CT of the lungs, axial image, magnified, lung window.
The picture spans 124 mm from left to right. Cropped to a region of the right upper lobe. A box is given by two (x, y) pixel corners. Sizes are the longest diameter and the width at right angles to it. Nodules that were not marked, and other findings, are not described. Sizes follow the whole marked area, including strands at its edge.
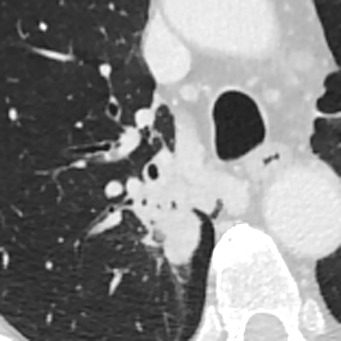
FINDINGS: Group of merging nodules or irregular mass in the right upper lobe, about 56 by 33 mm. Position: (136, 114)-(228, 266).